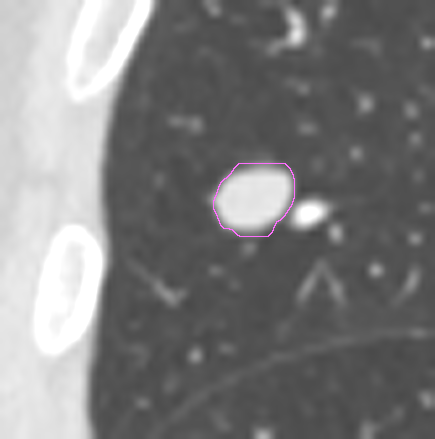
CT of the chest, magnified coronal reformatted image, lung window (level -600, width 1600 HU).
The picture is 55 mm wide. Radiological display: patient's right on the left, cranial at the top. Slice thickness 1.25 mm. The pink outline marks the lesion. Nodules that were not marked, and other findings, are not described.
FINDINGS: There is a solid nodule in the lung, measuring about 11 x 9 mm.
IMPRESSION: Solid nodule in the lung, 11 mm.